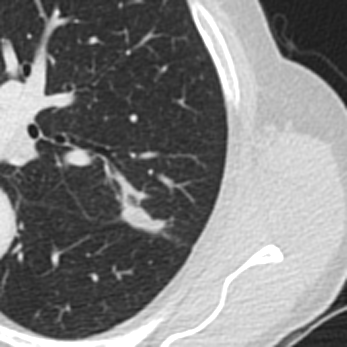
Thoracic CT, targeted axial slice, lung window.
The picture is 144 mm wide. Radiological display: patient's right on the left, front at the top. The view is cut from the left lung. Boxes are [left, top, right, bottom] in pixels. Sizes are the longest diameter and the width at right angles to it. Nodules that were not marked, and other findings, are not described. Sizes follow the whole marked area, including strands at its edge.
On this image: Cluster of touching nodules or irregular nodule in the left lung, about 2.4 x 1.0 cm. Location on the image: [117, 207, 174, 233].